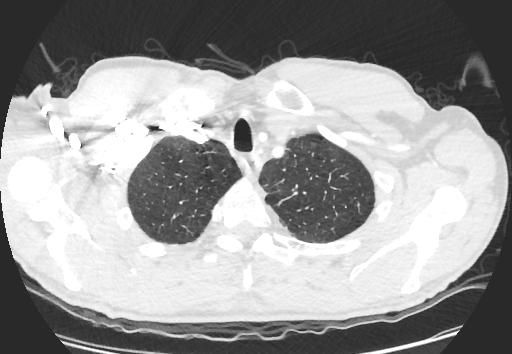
CT of the lungs, contrast-enhanced, series of three axial images, cranial to caudal, lung window settings.
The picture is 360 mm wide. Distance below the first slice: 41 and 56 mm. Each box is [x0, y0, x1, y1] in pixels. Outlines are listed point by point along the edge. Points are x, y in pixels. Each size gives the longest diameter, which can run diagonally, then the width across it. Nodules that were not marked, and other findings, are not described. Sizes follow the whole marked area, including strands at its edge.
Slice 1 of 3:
No nodule is marked on this slice.
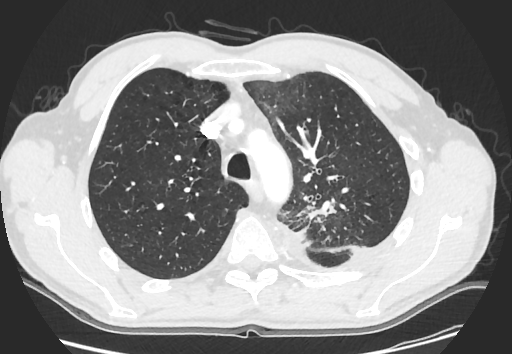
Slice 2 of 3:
Two lesions are seen on this slice. (1) 42 by 20 mm solid mass in the left lung, posterior, outline 280,224 286,236 289,250 303,261 321,267 310,260 306,255 306,247 309,243 301,243 304,240 303,234 306,228 300,232 293,232 286,226. (2) 30 by 13 mm solid mass in the left lung, posteriorly, outline 327,250 337,252 344,249 350,249 353,252 353,255 345,264 352,262 370,249 359,246 346,246.
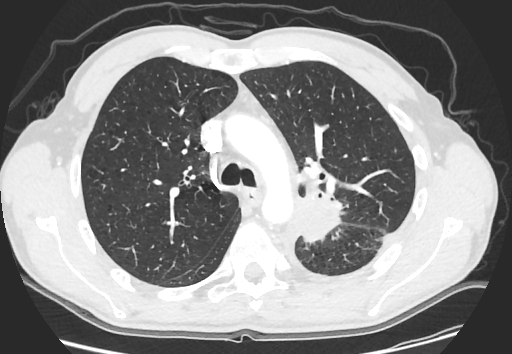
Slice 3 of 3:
A solid mass is seen in the left lung, posterior; it measures about 55 by 37 mm on this slice. It is of uniform soft-tissue density and hides the vessels within it. It lies within [287, 190, 342, 268].
Impression: These slices show multiple lesions in the left lung.